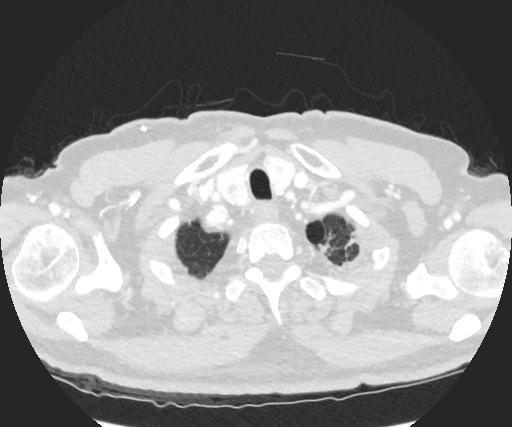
CT of the chest with intravenous contrast, series of five axial images, cranial to caudal, lung window settings.
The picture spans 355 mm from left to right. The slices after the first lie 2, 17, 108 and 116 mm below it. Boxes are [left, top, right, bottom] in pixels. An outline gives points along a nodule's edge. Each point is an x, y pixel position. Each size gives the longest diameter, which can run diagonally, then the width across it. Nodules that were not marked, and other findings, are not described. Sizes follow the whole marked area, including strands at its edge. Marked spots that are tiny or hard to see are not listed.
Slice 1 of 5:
Cluster of touching nodules or irregular nodule in the left upper lobe, posteriorly, about 10 by 8 mm. Position: [318, 243, 331, 253].
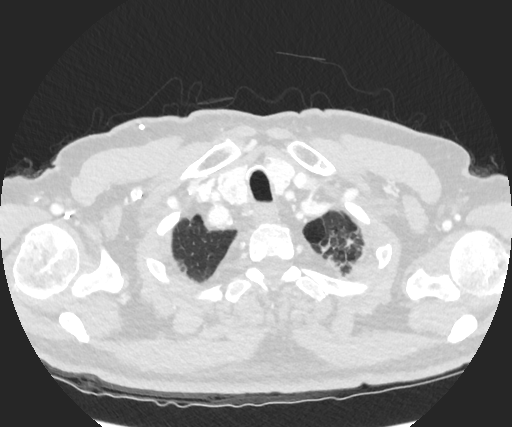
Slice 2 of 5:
At least two nodules are seen on this slice. (1) Irregular nodule or cluster of touching nodules, 11 by 6 mm, in the left upper lobe, posterior, outline 330,239 329,244 326,247 320,247 322,252 325,252 329,247. (2) Cluster of touching nodules or irregular nodule, 6 by 4 mm, in the upper zone of the left lung, within [345, 240, 352, 247].
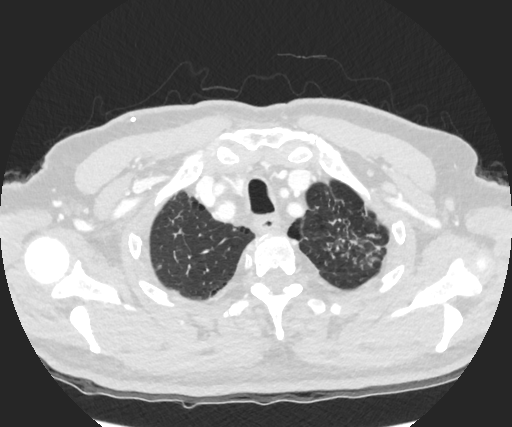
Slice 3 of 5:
Nodule in the upper zone of the right lung, posteriorly, about 5 by 3 mm. Location on the image: (160, 266).
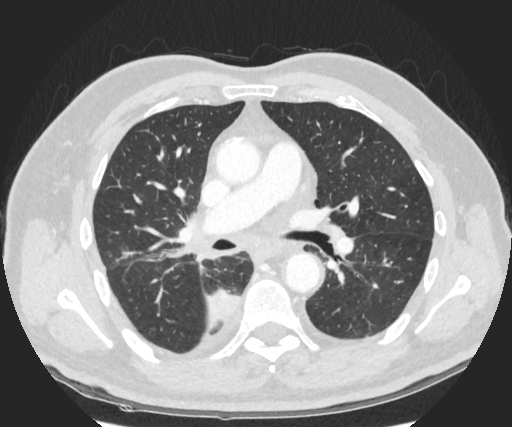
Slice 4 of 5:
At least two lesions are seen on this slice. (1) Group of merging nodules or irregular mass, 32 by 22 mm, in the mid zone of the right lung, posteriorly, outline 173,255 195,255 197,261 218,258 218,255 210,250 200,233 196,229 195,235 191,241. (2) 53 by 29 mm irregular mass or group of merging nodules in the right mid lung, posteriorly, within [187, 289, 240, 352].
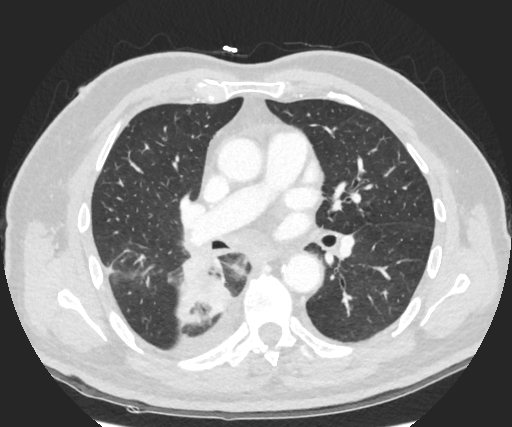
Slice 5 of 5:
A group of merging nodules or irregular mass is seen in the right mid zone, posterior; it measures about 79 by 54 mm on this slice. It is of uniform soft-tissue density and hides the vessels within it. It lies within [169, 243, 240, 352].
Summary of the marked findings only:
These slices show multiple lesions in both lungs.